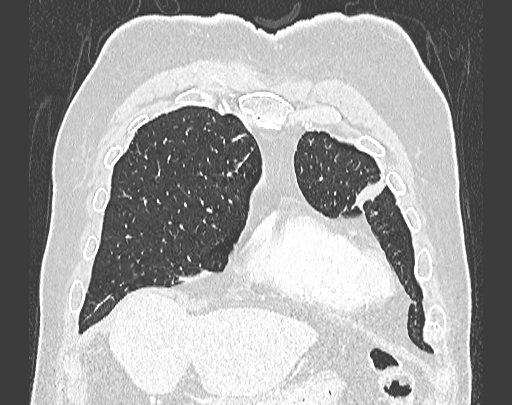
Chest CT, contrast-enhanced, coronal reconstruction, lung window.
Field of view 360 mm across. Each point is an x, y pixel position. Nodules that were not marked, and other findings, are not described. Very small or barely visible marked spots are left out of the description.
Findings: This plane shows a pulmonary nodule of about 4 mm in the right lung. Position: (128, 237).